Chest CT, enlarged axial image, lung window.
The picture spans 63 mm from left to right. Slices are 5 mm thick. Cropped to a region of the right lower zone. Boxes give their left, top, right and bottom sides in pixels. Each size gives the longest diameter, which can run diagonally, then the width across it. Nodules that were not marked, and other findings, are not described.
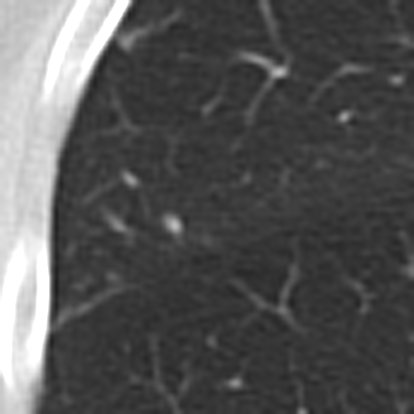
There is a lesion in the right lower zone, measuring about 0.5 x 0.3 cm. Position: left=164, top=212, right=187, bottom=240.